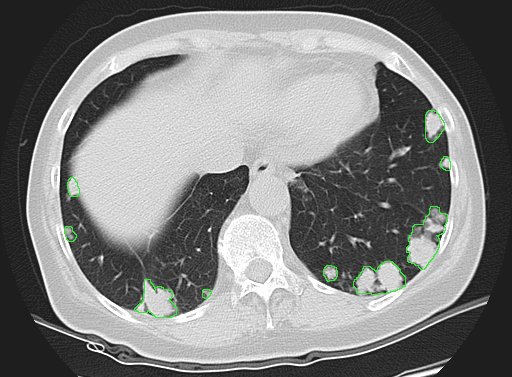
CT of the chest, axial slice, lung window (level -450, width 1500 HU).
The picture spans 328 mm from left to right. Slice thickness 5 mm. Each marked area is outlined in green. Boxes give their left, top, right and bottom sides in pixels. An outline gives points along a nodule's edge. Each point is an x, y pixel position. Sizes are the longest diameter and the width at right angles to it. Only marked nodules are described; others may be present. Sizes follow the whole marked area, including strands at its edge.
- Findings: This slice shows at least nine lesions. (1) 1.0 x 0.6 cm nodule in the right lower zone, within left=65, top=227, right=75, bottom=240. (2) 1.2 x 0.6 cm nodule in the lower zone of the right lung, subpleural, within left=68, top=178, right=78, bottom=195. (3) 2.9 x 2.5 cm irregular nodule or cluster of touching nodules in the right lower lobe, posteriorly, outline (145, 280) (144, 300) (135, 309) (148, 309) (156, 316) (175, 313) (175, 308) (168, 300) (170, 291) (160, 287) (155, 291) (149, 280). (4) Nodule, 0.6 x 0.4 cm, in the lower zone of the right lung, posterior, within left=203, top=290, right=210, bottom=297. (5) 1.0 x 0.8 cm nodule in the lower zone of the left lung, posterior, within left=324, top=266, right=336, bottom=280. (6) Solid mass, 3.3 x 1.9 cm, in the left lower lobe, posteriorly, in contact with the chest wall pleura, outline (404, 277) (391, 262) (385, 262) (378, 268) (376, 272) (369, 267) (364, 267) (359, 277) (355, 280) (354, 285) (357, 288) (358, 292) (385, 292) (394, 290) (404, 285). (7) Solid mass, 4.1 x 2.1 cm, in the left lower lobe, posterior, abutting the pleura, outline (436, 207) (431, 207) (423, 225) (413, 227) (409, 238) (408, 260) (421, 268) (438, 246) (435, 235) (444, 229) (446, 215) (440, 214). (8) 2.0 x 1.2 cm solid nodule in the left lower lung, outline (429, 111) (426, 115) (426, 137) (429, 141) (432, 141) (443, 128) (443, 123) (435, 112). (9) 0.8 x 0.6 cm solid nodule in the left lower lung, within left=441, top=157, right=449, bottom=169.